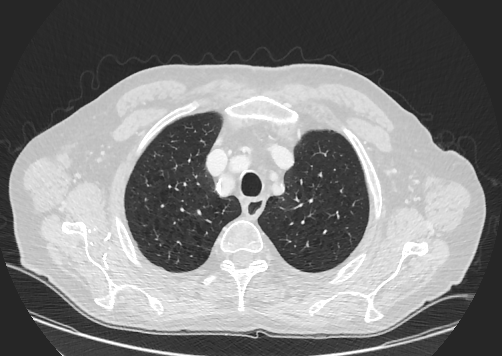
CT of the chest with intravenous contrast, six axial slices from top to bottom, lung window (level -500, width 1500 HU).
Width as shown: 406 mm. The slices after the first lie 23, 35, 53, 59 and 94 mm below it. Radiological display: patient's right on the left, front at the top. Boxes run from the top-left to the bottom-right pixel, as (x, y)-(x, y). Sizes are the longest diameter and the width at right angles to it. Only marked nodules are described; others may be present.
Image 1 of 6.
No nodule is marked on this slice.
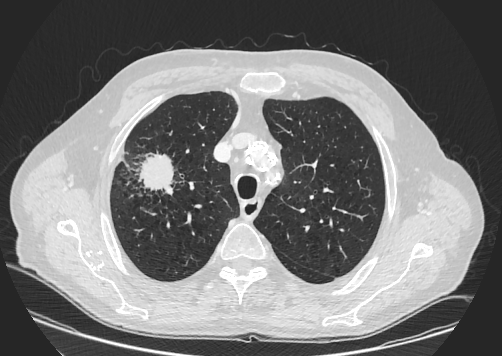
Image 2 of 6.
This slice shows a solid mass of about 3.5 x 3.0 cm in the right upper zone. It is larger on the slices below. It lies within (139, 154)-(172, 194).
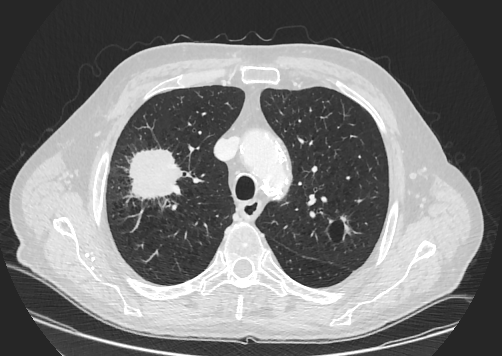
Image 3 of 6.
It measures about 4.5 x 4.3 cm on this slice. It is of uniform soft-tissue density and hides the vessels within it. Its bounding box is (130, 149)-(183, 198).
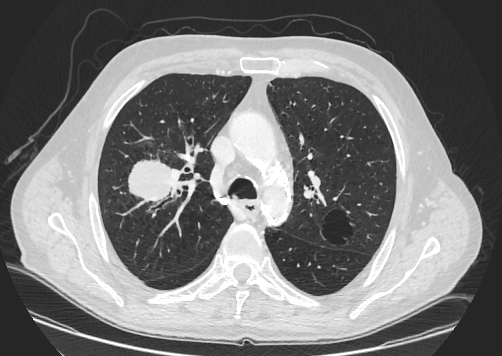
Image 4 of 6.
At this level it is about 3.7 x 3.5 cm. Its bounding box is (129, 161)-(172, 200).
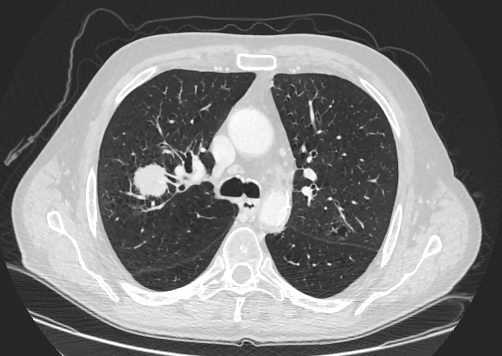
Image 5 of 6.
About 2.9 x 2.8 cm here. It is larger on the slices above. Its bounding box is (134, 165)-(168, 196).
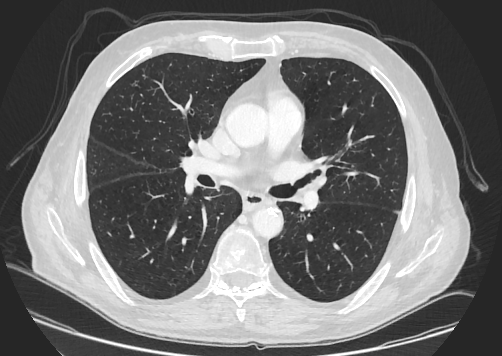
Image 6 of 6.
No nodule is marked on this slice.
IMPRESSION: Solid mass in the right upper lung. It has a volume of about 43 mL and a craniocaudal extent of 48 mm.